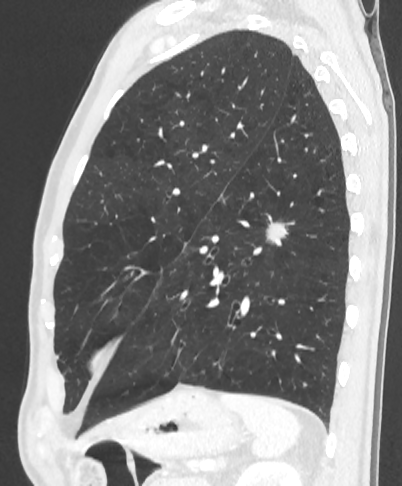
Thoracic CT with intravenous contrast, sagittal reformat, lung window (level -600, width 1500 HU).
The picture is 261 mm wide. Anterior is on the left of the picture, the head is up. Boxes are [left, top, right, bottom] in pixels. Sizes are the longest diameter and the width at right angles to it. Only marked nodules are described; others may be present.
Description: A solid nodule is seen in the mid zone, posterior; it measures about 1.7 x 1.4 cm on this plane. Its bounding box is [265, 223, 288, 243].